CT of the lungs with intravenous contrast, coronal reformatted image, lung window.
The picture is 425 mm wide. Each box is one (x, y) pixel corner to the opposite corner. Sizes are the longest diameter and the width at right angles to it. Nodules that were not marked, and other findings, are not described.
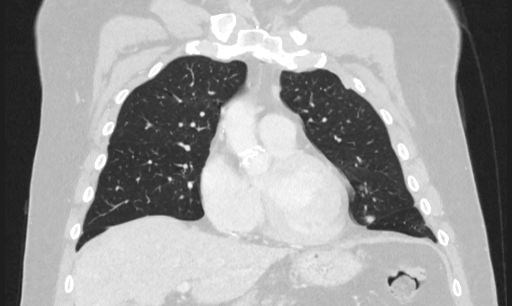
On this image: A solid nodule is seen in the basal zone of the left lung; it measures about 7 mm on this plane. It lies within (366, 217) to (374, 223).